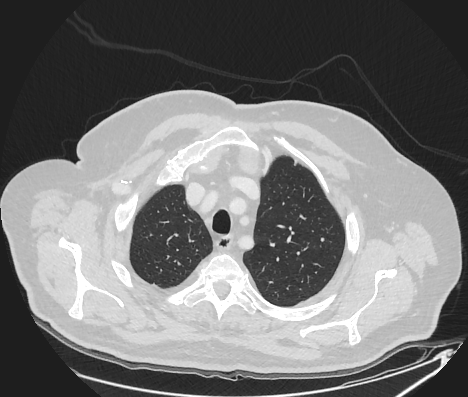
Chest CT, an overview slice, then enlarged views.
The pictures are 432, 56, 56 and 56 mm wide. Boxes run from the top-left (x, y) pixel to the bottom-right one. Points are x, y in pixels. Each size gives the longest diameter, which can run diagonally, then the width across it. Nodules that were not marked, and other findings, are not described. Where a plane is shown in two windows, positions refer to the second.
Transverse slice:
There is a pulmonary nodule in the upper zone of the left lung, surrounded by aerated lung, measuring about 4 mm. Position: (322, 239).
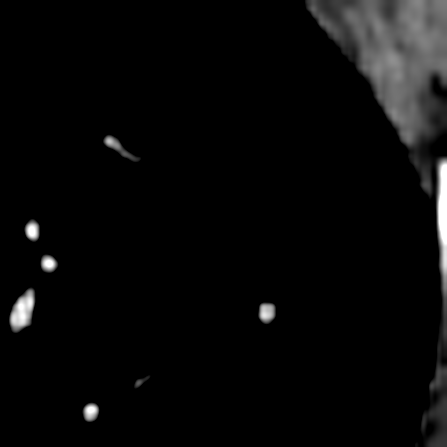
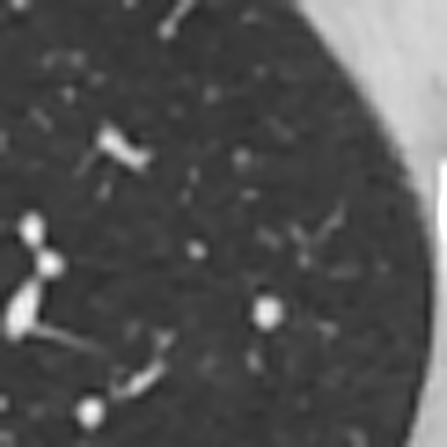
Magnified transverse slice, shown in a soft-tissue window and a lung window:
There is a pulmonary nodule in the left upper lung, surrounded by aerated lung, measuring about 4 mm. Position: (256, 300) to (285, 329).
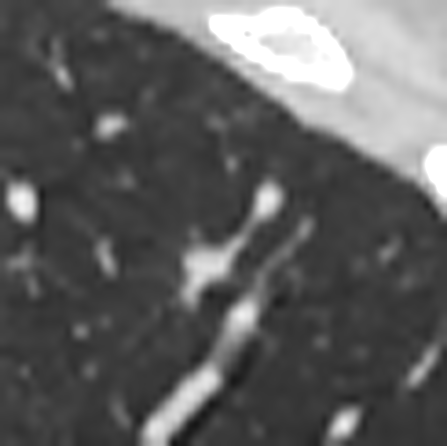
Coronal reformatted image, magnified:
Two nodules are seen on this plane. (1) 7 x 5 mm solid pulmonary nodule in the left lung, within (188, 248) to (239, 286). (2) Pulmonary nodule, 5 x 3 mm, in the left upper zone, within (258, 179) to (284, 217).
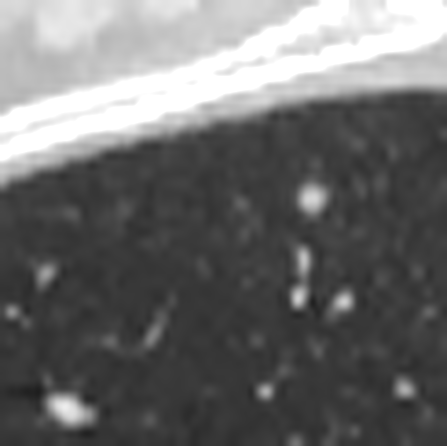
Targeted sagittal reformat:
A pulmonary nodule is seen in the left upper zone; it measures about 5 mm on this plane. Position: (301, 179) to (328, 217).
IMPRESSION: These slices show two nodules in the left lung.